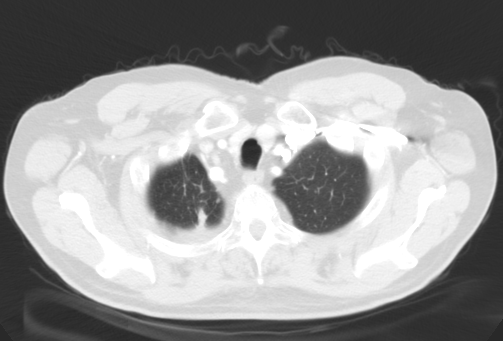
Chest CT, contrast-enhanced, six axial slices from top to bottom, lung window settings.
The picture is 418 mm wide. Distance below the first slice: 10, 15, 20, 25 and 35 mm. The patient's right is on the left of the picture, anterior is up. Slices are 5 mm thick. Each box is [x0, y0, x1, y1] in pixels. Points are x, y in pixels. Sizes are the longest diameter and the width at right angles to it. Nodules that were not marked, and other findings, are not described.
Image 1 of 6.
Pulmonary nodule in the right lung, about 5 mm. Position: (218, 201).
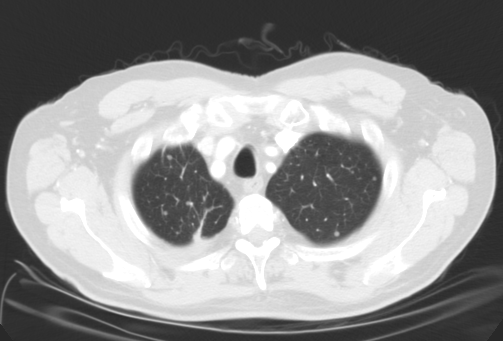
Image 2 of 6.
This slice shows six pulmonary nodules. (1) 4 mm pulmonary nodule in the right lung, away from the chest wall, at (165, 213). (2) Pulmonary nodule, 6 x 4 mm, in the right lung, anterior, peripheral, within [167, 155, 173, 159]. (3) 3 mm pulmonary nodule in the right lung, anterior, at (171, 166). (4) 4 x 2 mm pulmonary nodule in the right lung, away from the chest wall, at (187, 203). (5) Pulmonary nodule, 5 mm, in the left upper lung, posterior, peripheral, at (338, 233). (6) 3 mm pulmonary nodule in the left upper zone, subpleural, at (374, 179).
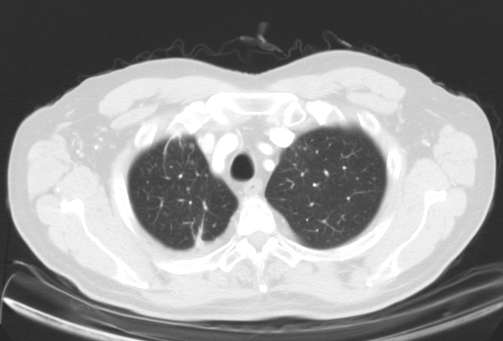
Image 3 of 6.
There are four pulmonary nodules on this slice. (1) 3 mm pulmonary nodule in the right lung, away from the chest wall, at (188, 190). (2) 5 mm pulmonary nodule in the right lung, anteriorly, at (191, 146). (3) 5 mm pulmonary nodule in the right lung, anterior, at (192, 162). (4) Pulmonary nodule, 3 mm, in the right lung, at (206, 175).
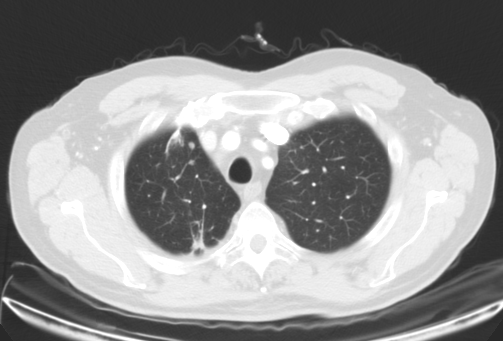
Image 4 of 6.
This slice shows four pulmonary nodules. (1) 6 x 4 mm pulmonary nodule in the right lung, anteriorly, at (191, 145). (2) 6 mm pulmonary nodule in the right lung, anteriorly, away from the chest wall, at (192, 161). (3) Pulmonary nodule, 10 x 10 mm, in the right lung, posteriorly, within [193, 240, 204, 249]. (4) Pulmonary nodule, 3 mm, in the right lung, posteriorly, at (200, 232).
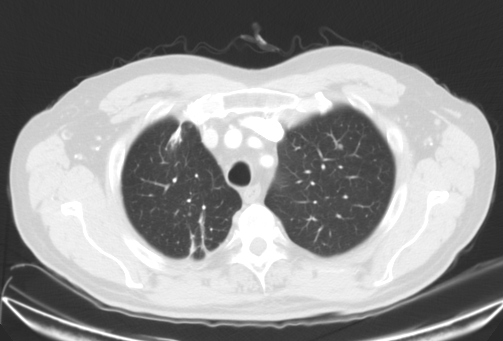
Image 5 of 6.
There are two pulmonary nodules on this slice. (1) 4 mm pulmonary nodule in the right lung, away from the chest wall, at (189, 214). (2) 6 x 4 mm pulmonary nodule in the left upper lung, anteriorly, away from the chest wall, at (341, 147).
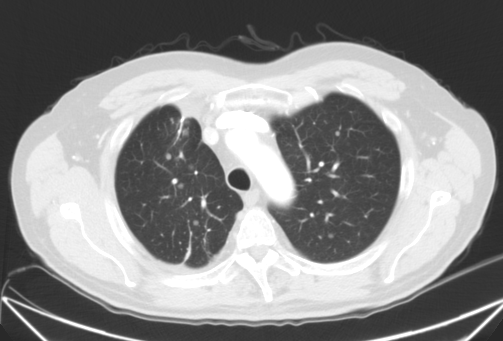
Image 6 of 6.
There are six pulmonary nodules on this slice. (1) Pulmonary nodule, 6 mm, in the right lung, surrounded by aerated lung, at (168, 156). (2) 5 mm pulmonary nodule in the right lung, surrounded by aerated lung, at (181, 186). (3) Pulmonary nodule, 6 mm, in the right lung, anteriorly, at (186, 132). (4) Pulmonary nodule, 6 x 4 mm, in the right lung, posteriorly, surrounded by aerated lung, at (195, 222). (5) Pulmonary nodule, 5 mm, in the left upper zone, posterior, away from the chest wall, at (331, 237). (6) 5 mm pulmonary nodule in the upper zone of the left lung, anteriorly, surrounded by aerated lung, at (338, 133).
Conclusion: These slices show multiple nodules in both lungs.